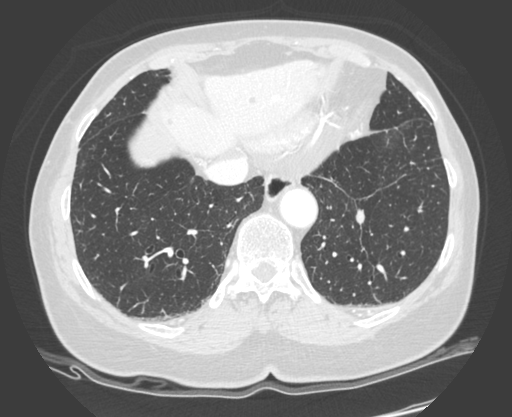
Thoracic CT, an overview slice, then enlarged views.
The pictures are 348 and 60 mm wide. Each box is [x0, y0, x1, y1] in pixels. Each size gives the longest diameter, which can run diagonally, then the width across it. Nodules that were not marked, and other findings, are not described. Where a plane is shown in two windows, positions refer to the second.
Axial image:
A solid nodule is seen in the left lower lobe, surrounded by aerated lung; it measures about 11 x 6 mm on this slice. Position: [356, 209, 364, 224].
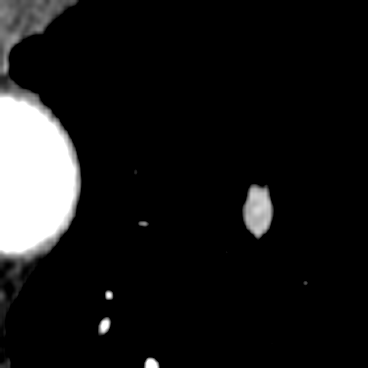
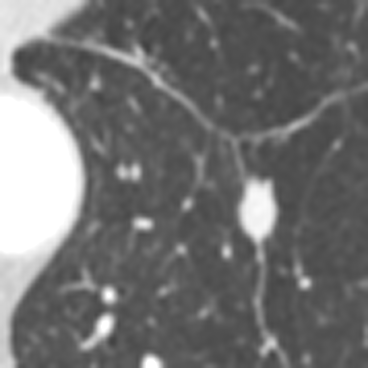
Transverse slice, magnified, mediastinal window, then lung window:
An ovoid solid nodule is seen in the lung, away from the chest wall; it measures about 11 x 6 mm on this slice. It lies within [240, 179, 276, 243].
Summary: Solid nodule in the left lower lobe, up to 11 mm on these images.